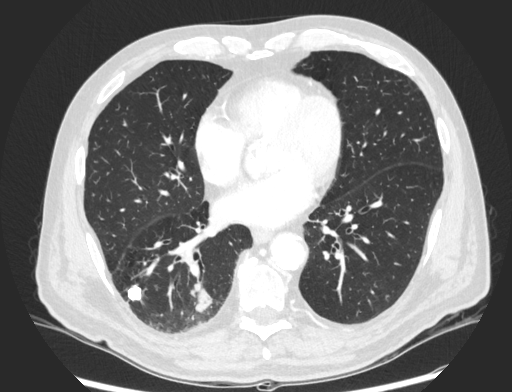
Thoracic CT with intravenous contrast, an overview slice, then enlarged views.
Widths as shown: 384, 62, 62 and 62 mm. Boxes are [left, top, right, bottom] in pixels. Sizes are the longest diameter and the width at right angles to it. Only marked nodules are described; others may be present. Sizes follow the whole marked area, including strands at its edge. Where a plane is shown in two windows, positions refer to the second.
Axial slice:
At least two nodules are seen on this slice. (1) 13 by 11 mm pulmonary nodule in the right lower zone, posteriorly, peripheral, within [128, 285, 141, 301]. (2) Cluster of touching nodules or irregular nodule, 23 by 16 mm, in the right mid lung, posterior, within [190, 282, 212, 312].
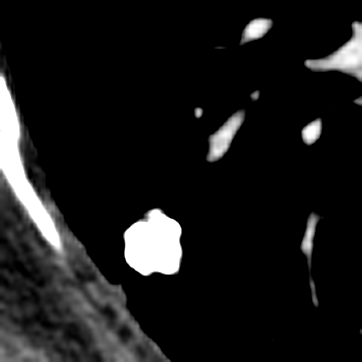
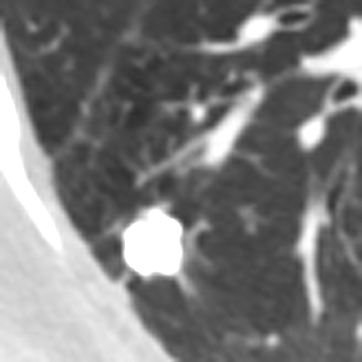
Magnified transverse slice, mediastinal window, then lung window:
There is a pulmonary nodule in the lower zone of the right lung, subpleural, measuring about 13 by 11 mm. It lies within [124, 207, 184, 282].
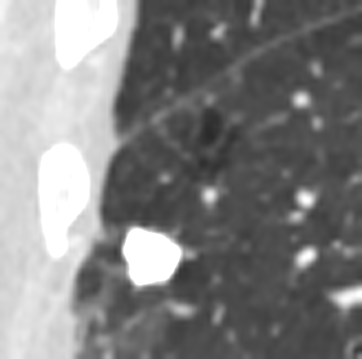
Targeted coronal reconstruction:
This plane shows a pulmonary nodule of about 12 by 11 mm in the right lower zone. Location on the image: [123, 230, 184, 287].
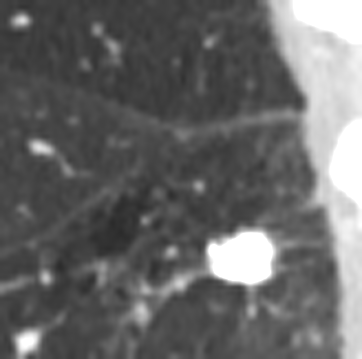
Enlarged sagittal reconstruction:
There is a pulmonary nodule in the lower zone of the right lung, measuring about 12 by 11 mm. Location on the image: [208, 230, 278, 287].
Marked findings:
These slices show multiple nodules in the right lung.